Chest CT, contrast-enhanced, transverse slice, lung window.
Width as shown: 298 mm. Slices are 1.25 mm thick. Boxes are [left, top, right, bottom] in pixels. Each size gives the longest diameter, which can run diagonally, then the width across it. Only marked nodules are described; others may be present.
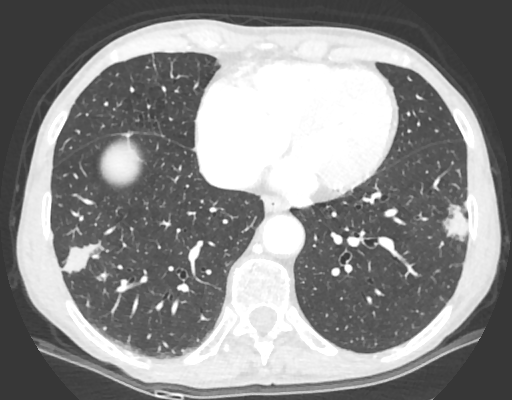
On this image: This slice shows two pulmonary nodules. (1) 2.3 x 1.2 cm solid nodule in the lower zone of the right lung, within [64, 244, 96, 270]. (2) Solid nodule, 1.7 x 1.2 cm, in the left lower lung, within [448, 210, 467, 238].
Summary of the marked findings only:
Two pulmonary nodules, one in each lung, the largest 2.3 cm on this slice.